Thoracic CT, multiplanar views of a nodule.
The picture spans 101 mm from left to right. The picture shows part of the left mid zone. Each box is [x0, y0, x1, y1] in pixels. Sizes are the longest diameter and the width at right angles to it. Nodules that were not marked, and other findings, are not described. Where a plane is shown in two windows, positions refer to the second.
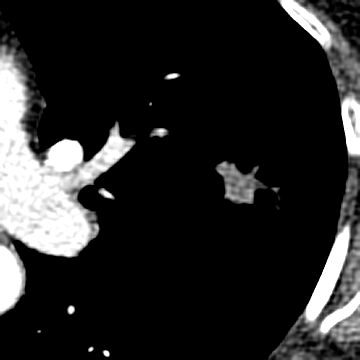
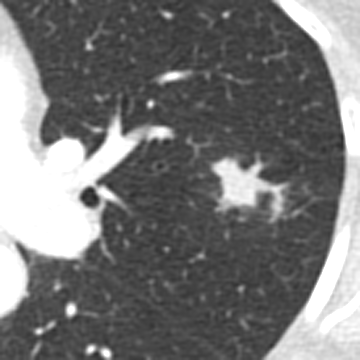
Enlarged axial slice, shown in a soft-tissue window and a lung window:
There is a solid nodule in the left mid lung, surrounded by aerated lung, measuring about 1.8 x 1.6 cm. It is of uniform soft-tissue density and hides the vessels within it. It lies within [213, 158, 270, 216].
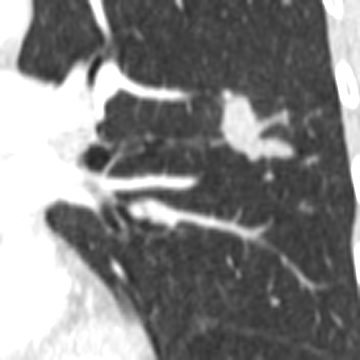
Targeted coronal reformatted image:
There is a solid nodule in the left mid zone, measuring about 2.1 x 1.2 cm. It lies within [222, 100, 274, 156].
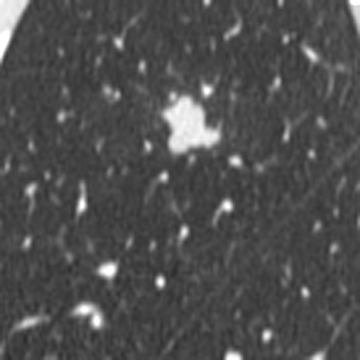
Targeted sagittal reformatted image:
Solid nodule in the left mid zone, about 1.8 x 1.5 cm. It lies within [164, 100, 221, 149].
Conclusion: Solid nodule in the mid zone of the left lung, up to 2.1 cm on these images.